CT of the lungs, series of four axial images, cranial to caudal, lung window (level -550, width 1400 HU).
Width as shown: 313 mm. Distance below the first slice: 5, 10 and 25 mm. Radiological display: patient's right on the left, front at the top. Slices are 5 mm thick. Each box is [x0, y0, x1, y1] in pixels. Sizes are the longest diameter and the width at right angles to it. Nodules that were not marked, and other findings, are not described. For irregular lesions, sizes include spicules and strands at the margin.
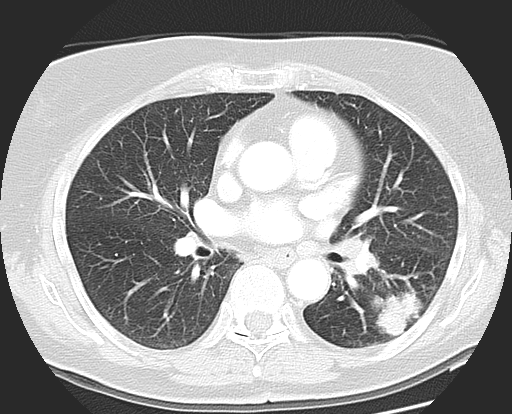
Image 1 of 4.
Solid mass in the mid zone of the left lung, posterior, in contact with the chest wall pleura, about 33 by 30 mm. It is dense throughout, with no ground-glass part. Location on the image: [371, 292, 423, 337].
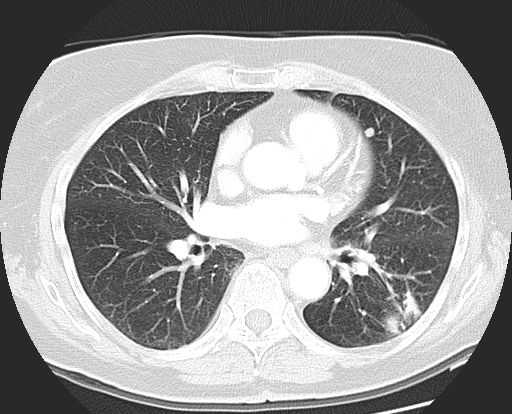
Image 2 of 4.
The mass measures about 26 by 17 mm here. Its bounding box is [385, 293, 421, 332].
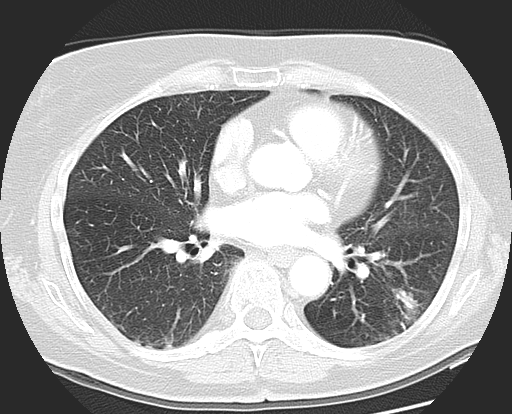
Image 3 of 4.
About 16 by 9 mm here. It lies within [396, 290, 415, 311].
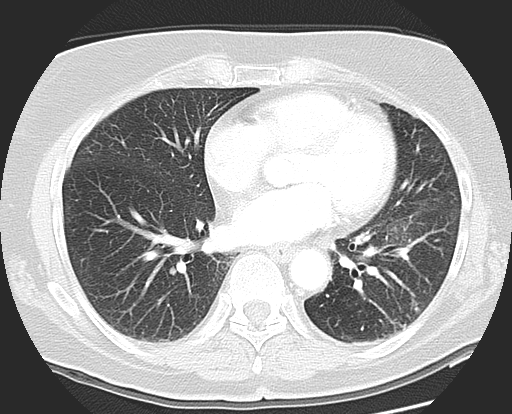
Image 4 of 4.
No nodule is recorded at this level.
Summary: Solid mass in the left mid zone, up to 33 mm on these images.